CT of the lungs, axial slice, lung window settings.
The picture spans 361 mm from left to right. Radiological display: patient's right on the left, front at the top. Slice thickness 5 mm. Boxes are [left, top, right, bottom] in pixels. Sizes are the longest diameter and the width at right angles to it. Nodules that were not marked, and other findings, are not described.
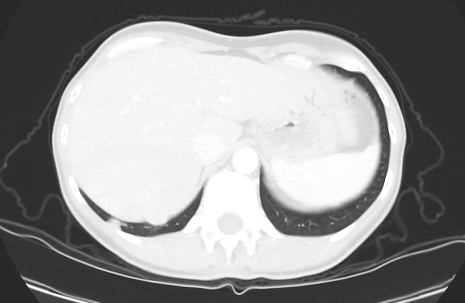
- Findings: Oval pulmonary nodule in the right basal lung, about 13 x 8 mm.
- Position: [107, 218, 121, 229].
- Impression: Pulmonary nodule in the right basal zone, 13 mm.